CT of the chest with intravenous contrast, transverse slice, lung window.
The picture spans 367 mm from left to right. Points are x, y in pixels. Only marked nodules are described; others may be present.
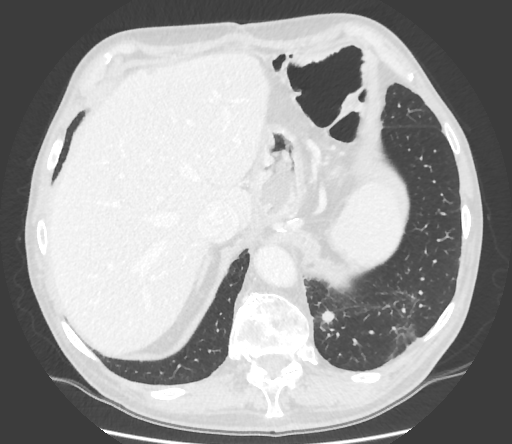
{"findings": "A solid nodule is seen in the left lower lobe, posterior; it measures about 1.1 x 0.9 cm on this slice.", "position": "It lies at (328, 316)."}